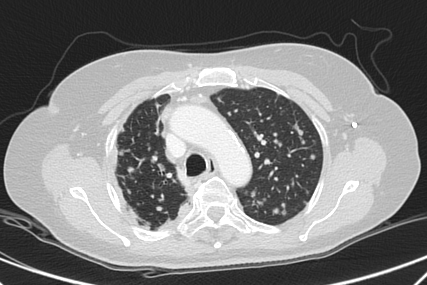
CT of the chest with intravenous contrast, axial slice, lung window.
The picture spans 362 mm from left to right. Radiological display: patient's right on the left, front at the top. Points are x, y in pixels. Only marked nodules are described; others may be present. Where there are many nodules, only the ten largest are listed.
On this image: This slice shows many nodules. (1) Nodule, 4 mm, anterior, at (229, 113). (2) Solid nodule, 6 x 4 mm, in the upper zone of the left lung, posteriorly, at (253, 193). (3) 6 x 3 mm solid nodule in the left upper zone, posterior, at (260, 203). (4) Nodule, 6 mm, in the left upper zone, posteriorly, subpleural, at (276, 211). (5) 8 x 4 mm irregular nodule or cluster of touching nodules in the left upper lung, surrounded by aerated lung, at (276, 141). (6) Nodule, 5 x 3 mm, in the upper zone of the left lung, posteriorly, peripheral, at (284, 205). (7) Nodule, 5 mm, in the upper zone of the left lung, posteriorly, peripheral, at (284, 212). (8) Cluster of touching nodules or irregular nodule, 11 x 7 mm, in the left upper zone, close to the pleura, at (296, 127). (9) 4 mm nodule in the upper zone of the left lung, at (303, 142). (10) Nodule, 6 mm, in the upper zone of the left lung, subpleural, at (313, 157).
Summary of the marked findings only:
Multiple pulmonary nodules, up to 11 mm here.